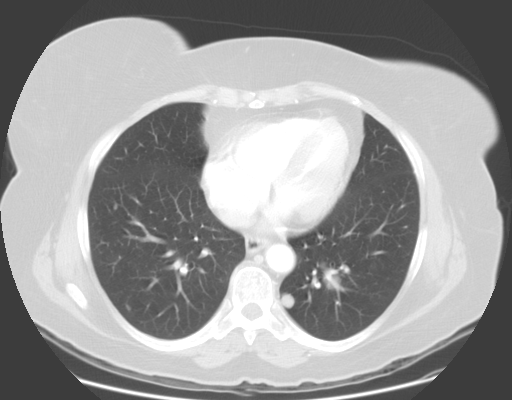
CT of the chest, contrast-enhanced, transverse slice, lung window (level -600, width 1600 HU).
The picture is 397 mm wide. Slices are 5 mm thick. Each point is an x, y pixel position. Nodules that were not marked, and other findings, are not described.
This slice shows two pulmonary nodules. (1) 14 x 12 mm nodule in the lower zone of the left lung, posterior, at (288, 302). (2) 13 x 10 mm solid nodule in the left lung, posterior, at (334, 283).